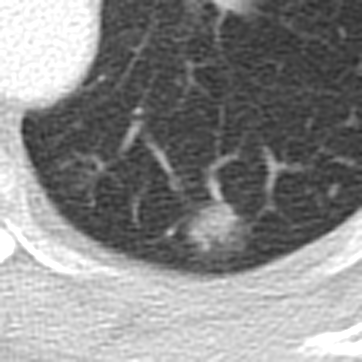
Chest CT, magnified axial slice, lung window (level -450, width 1500 HU).
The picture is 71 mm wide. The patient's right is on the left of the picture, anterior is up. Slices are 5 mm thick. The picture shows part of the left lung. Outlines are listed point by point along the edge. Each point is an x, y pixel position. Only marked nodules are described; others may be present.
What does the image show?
Solid nodule in the left lung, about 11 by 10 mm.
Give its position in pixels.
Outline: 232,203 218,203 191,220 191,240 211,256 220,256 237,242 240,217.